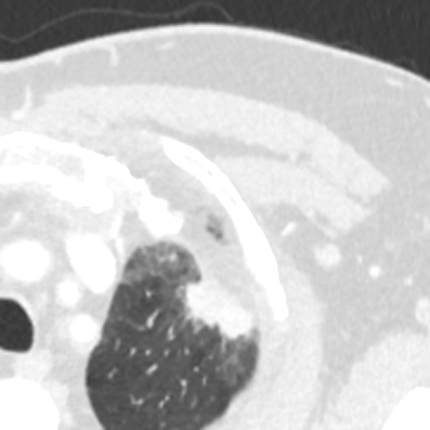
CT of the chest, eight enlarged axial slices from top to bottom, lung window settings.
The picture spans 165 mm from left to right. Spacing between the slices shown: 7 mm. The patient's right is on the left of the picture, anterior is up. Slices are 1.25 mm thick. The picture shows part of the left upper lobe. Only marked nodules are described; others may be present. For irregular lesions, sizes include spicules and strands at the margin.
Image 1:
This slice shows a solid lesion of about 28 x 15 mm in the left upper lobe.
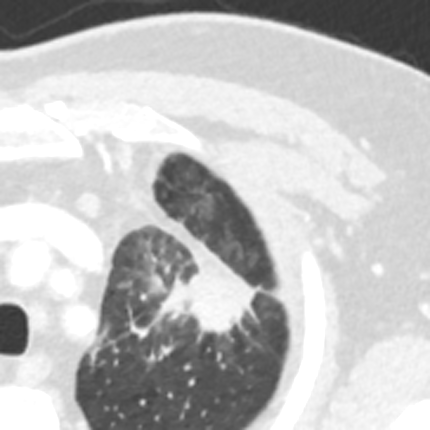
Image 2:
A solid lesion is seen in the left upper lobe; it measures about 36 x 25 mm on this slice.
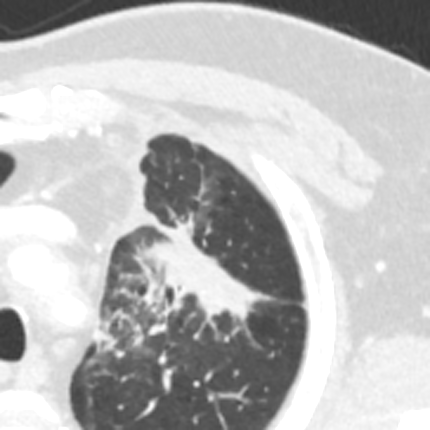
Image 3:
A solid lesion is seen in the left upper lobe; it measures about 49 x 29 mm on this slice.
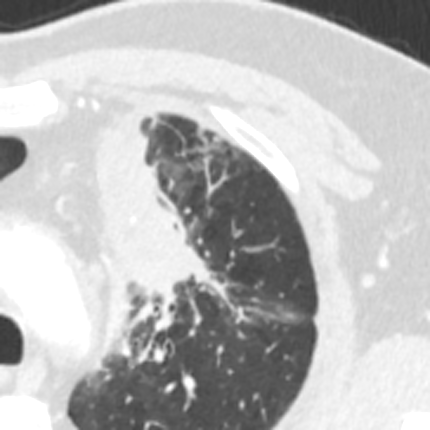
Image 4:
A lobulated or irregular solid lesion is seen in the left upper lobe, abutting the mediastinal or hilar structures; it measures about 71 x 36 mm on this slice. It is dense throughout, with no ground-glass part.
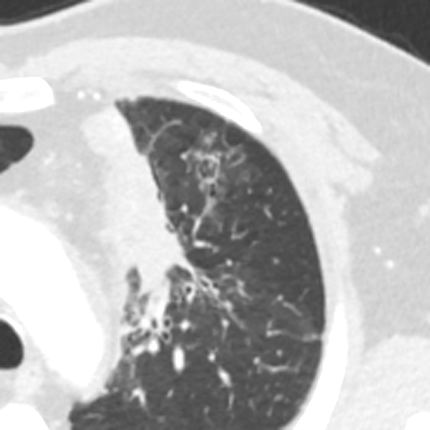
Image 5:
There is a solid lesion in the left upper lobe, abutting the mediastinal or hilar structures, measuring about 77 x 36 mm.
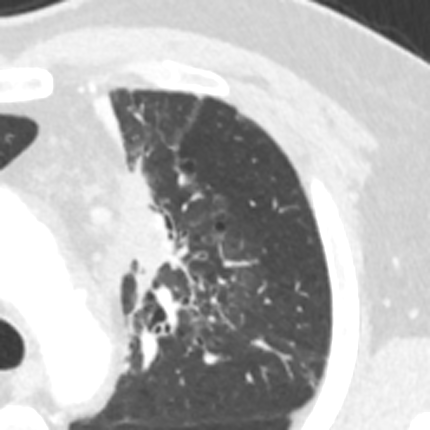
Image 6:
There is a solid lesion in the left upper lobe, measuring about 48 x 23 mm.
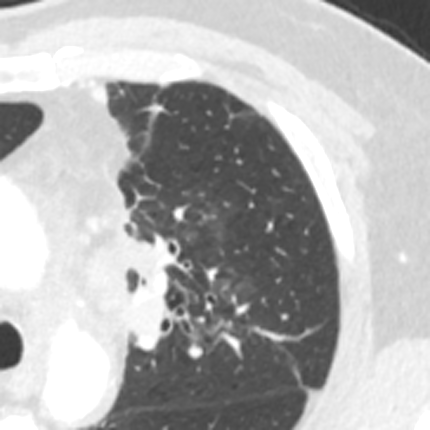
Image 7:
Solid lesion in the left upper lobe, about 39 x 28 mm.
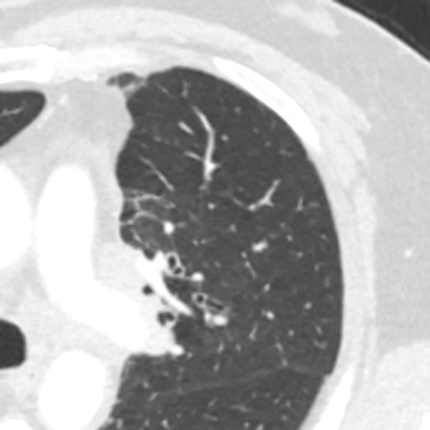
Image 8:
This slice shows a solid lesion of about 40 x 15 mm in the left upper lobe.
Conclusion: Solid lesion in the left upper lobe, up to 77 mm on these images.